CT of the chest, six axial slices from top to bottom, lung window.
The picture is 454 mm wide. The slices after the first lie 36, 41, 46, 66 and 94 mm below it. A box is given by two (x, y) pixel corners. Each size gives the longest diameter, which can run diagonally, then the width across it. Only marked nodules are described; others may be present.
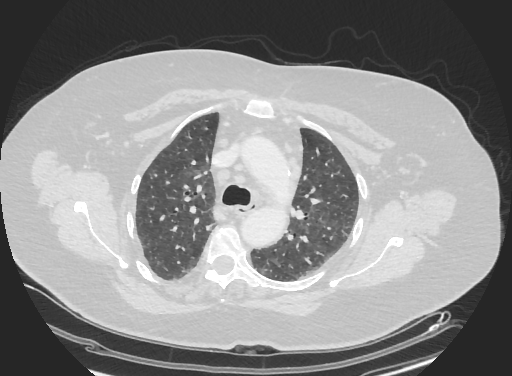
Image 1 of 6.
No nodule is recorded at this level.
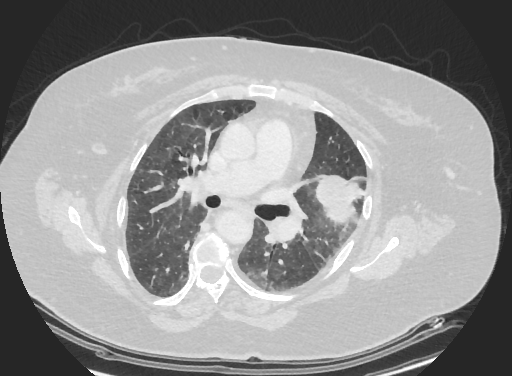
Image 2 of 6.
There is a solid mass in the left lung, measuring about 4.8 x 4.0 cm. It lies within (317, 175)-(365, 222).
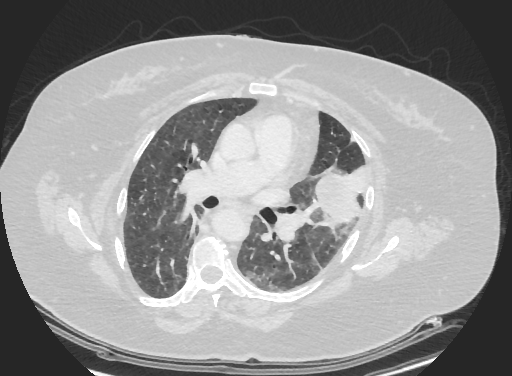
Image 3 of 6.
About 6.5 x 4.6 cm here. Position: (316, 165)-(371, 228).
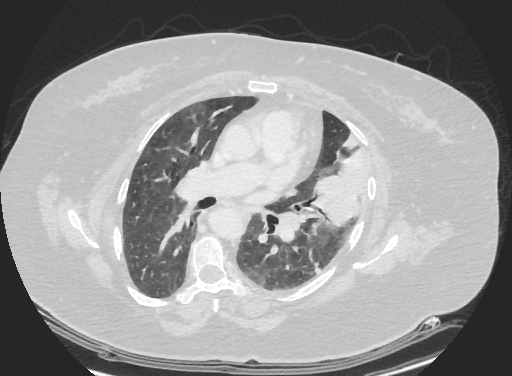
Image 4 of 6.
About 7.4 x 4.5 cm here. It is of uniform soft-tissue density and hides the vessels within it. It lies within (313, 147)-(372, 226).
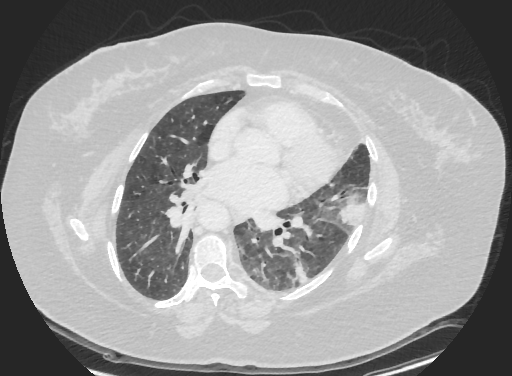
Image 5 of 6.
About 2.6 x 2.0 cm here. Its bounding box is (340, 201)-(366, 225).
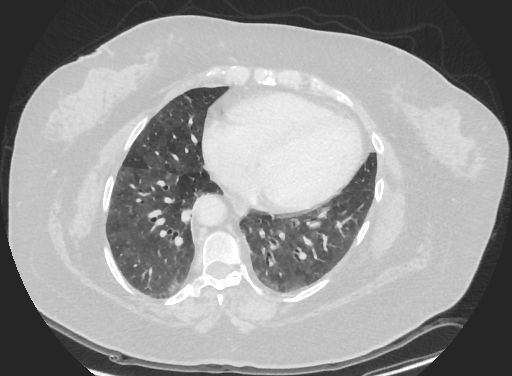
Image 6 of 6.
No nodule is marked on this slice.
Conclusion: Solid mass in the left lung, up to 7.4 cm on these images.